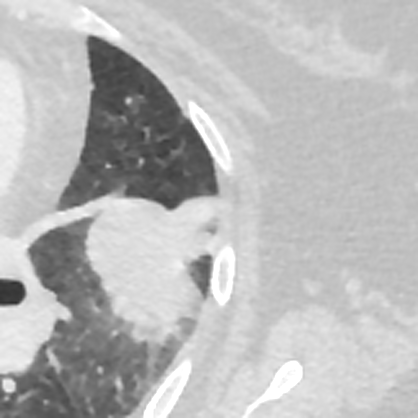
CT of the chest, magnified transverse slice, lung window (level -500, width 1500 HU).
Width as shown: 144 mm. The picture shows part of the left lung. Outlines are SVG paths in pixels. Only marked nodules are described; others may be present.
FINDINGS: A solid mass is seen in the left lung; it measures about 5.2 x 4.6 cm on this slice. Outline: M219 201H195L177 212L135 204L101 217L88 241V262L119 316L161 336L192 318L198 291L185 264L205 254L210 238L200 229Z.